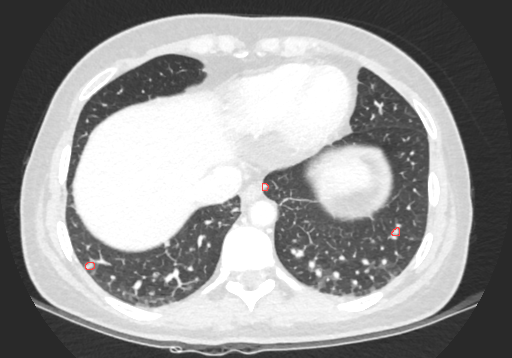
CT of the lungs, axial slice, lung window settings.
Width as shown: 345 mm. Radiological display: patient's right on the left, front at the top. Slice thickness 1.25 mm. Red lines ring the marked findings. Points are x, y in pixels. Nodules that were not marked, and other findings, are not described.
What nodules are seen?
There are three pulmonary nodules on this slice. (1) 0.6 x 0.4 cm lung nodule in the right lower zone, posterior, in contact with the chest wall pleura, at (90, 265). (2) 0.4 x 0.4 cm lung nodule, at (265, 186). (3) Lung nodule, 0.5 x 0.4 cm, in the left lower lung, away from the chest wall, at (396, 232).